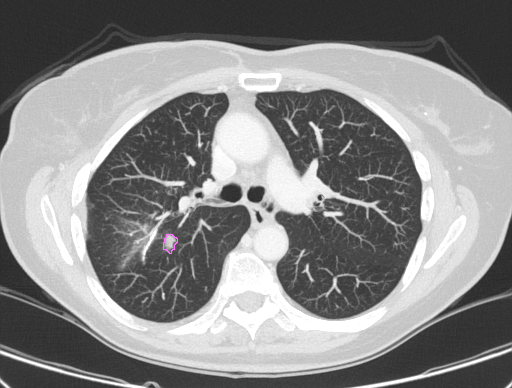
CT of the chest, contrast-enhanced, axial maximum intensity projection, 8 mm slab, lung window settings.
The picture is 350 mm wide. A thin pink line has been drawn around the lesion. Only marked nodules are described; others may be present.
- Findings: Solid nodule in the right mid zone, about 1.2 x 1.0 cm.
- Impression: Mid zone of the right lung: solid nodule, 1.2 cm.